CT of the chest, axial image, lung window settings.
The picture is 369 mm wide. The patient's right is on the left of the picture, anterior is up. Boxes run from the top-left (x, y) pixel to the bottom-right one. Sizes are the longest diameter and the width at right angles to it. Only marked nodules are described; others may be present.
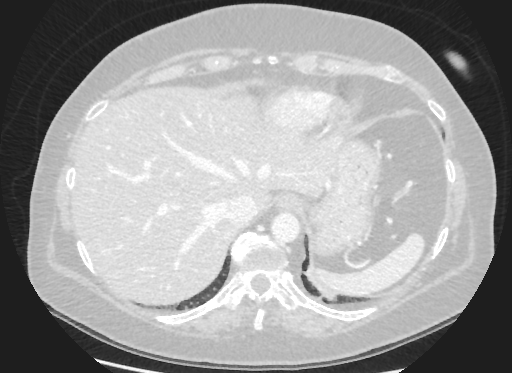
{"findings": "This slice shows a solid pulmonary nodule of about 1.3 x 0.6 cm in the basal zone of the left lung.", "position": "It lies within (320, 291) to (336, 300)."}